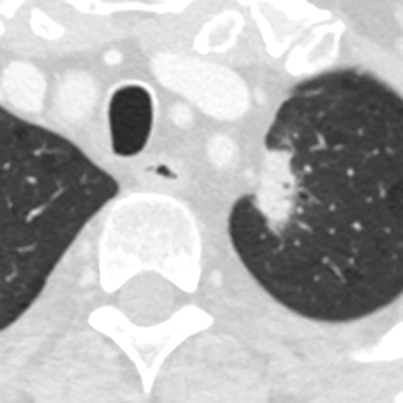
Chest CT, seven enlarged axial slices from top to bottom, lung window settings.
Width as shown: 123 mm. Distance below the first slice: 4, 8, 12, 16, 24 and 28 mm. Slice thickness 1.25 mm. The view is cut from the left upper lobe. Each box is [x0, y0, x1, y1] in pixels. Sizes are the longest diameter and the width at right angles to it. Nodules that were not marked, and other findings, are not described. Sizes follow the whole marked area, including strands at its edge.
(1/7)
A solid lung mass is seen in the left upper lobe; it measures about 2.1 x 1.2 cm on this slice. Location on the image: [259, 154, 293, 220].
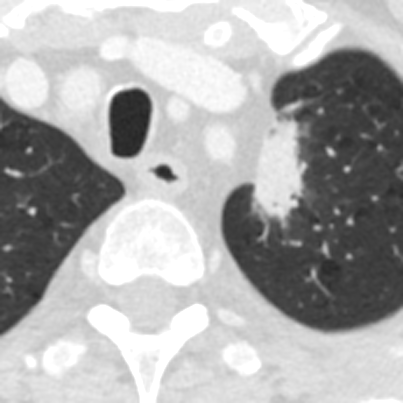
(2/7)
About 2.9 x 1.4 cm here. Position: [256, 124, 300, 218].
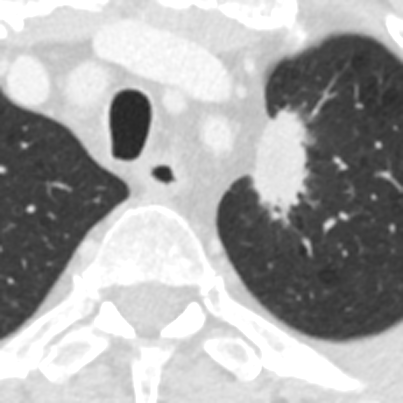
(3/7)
At this level it is about 2.9 x 1.6 cm. It is dense throughout, with no ground-glass part. Its bounding box is [254, 114, 304, 209].
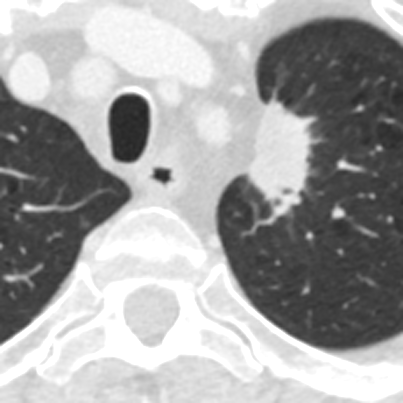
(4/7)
The lung mass measures about 3.3 x 2.0 cm here. It lies within [249, 105, 309, 213].
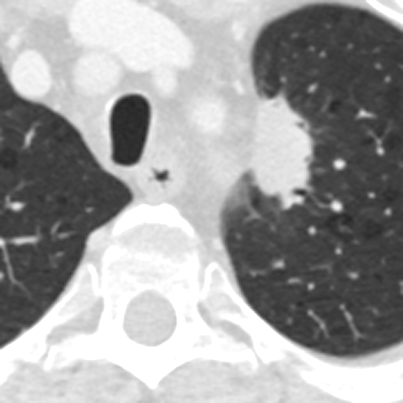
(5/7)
It measures about 3.2 x 1.9 cm on this slice. Its bounding box is [249, 100, 309, 205].
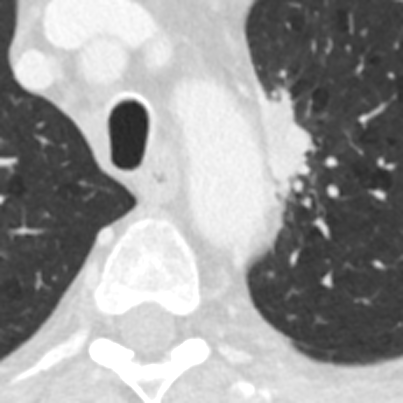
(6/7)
It measures about 3.0 x 1.5 cm on this slice. It lies within [261, 94, 309, 192].
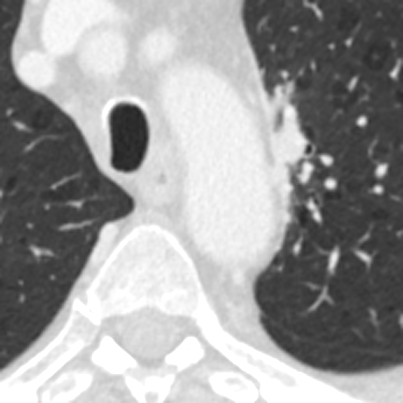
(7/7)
At this level it is about 2.3 x 1.0 cm. It lies within [270, 108, 303, 181].
Summary: Solid lung mass in the left upper lobe, up to 3.3 cm on these images.